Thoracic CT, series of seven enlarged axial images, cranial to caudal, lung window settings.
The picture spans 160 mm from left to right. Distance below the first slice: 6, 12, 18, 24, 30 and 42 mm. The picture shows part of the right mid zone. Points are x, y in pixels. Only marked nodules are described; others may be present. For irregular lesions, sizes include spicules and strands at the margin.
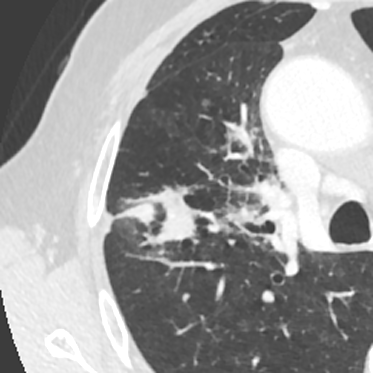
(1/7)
Solid mass in the mid zone of the right lung, about 35 by 26 mm.
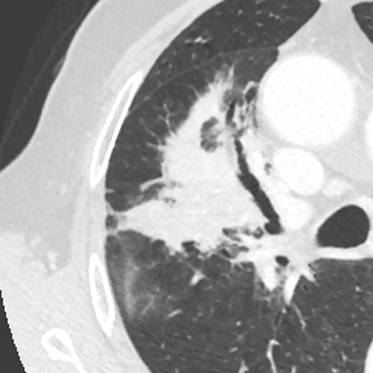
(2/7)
Solid mass in the right mid zone, about 77 by 55 mm.
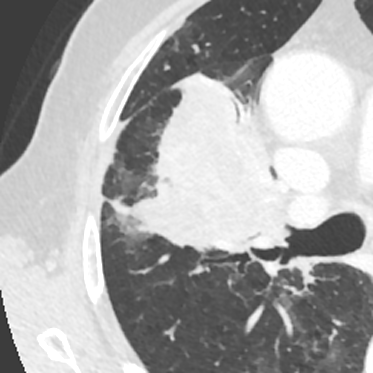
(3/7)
Solid mass in the mid zone of the right lung, abutting the mediastinal or hilar structures, about 84 by 66 mm.
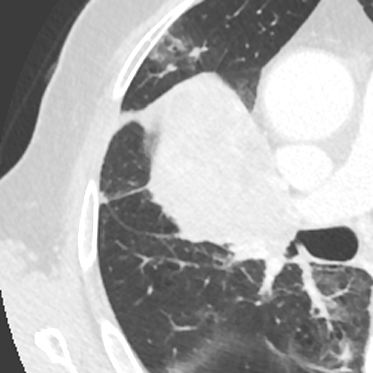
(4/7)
This slice shows a solid mass of about 92 by 66 mm in the mid zone of the right lung, against the mediastinum or hilum.
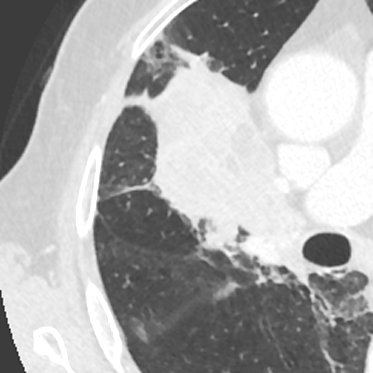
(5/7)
Irregular solid mass in the right mid zone, abutting the mediastinal or hilar structures, about 108 by 54 mm. It is dense throughout, with no ground-glass part.
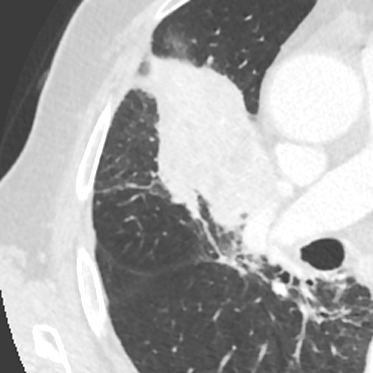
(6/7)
Solid mass in the right mid lung, against the mediastinum or hilum, about 82 by 49 mm.
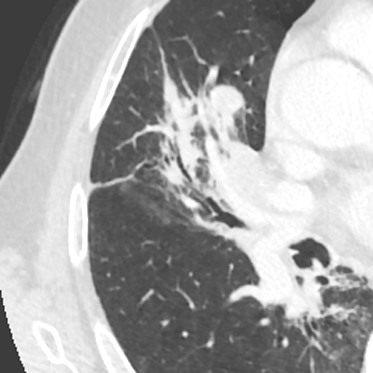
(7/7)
Two lesions are seen on this slice. (1) Solid mass, 48 by 24 mm, in the right mid zone, at (180, 123). (2) Solid mass, 54 by 19 mm, in the right mid zone, at (249, 175).
Conclusion: These slices show multiple lesions in the right lung.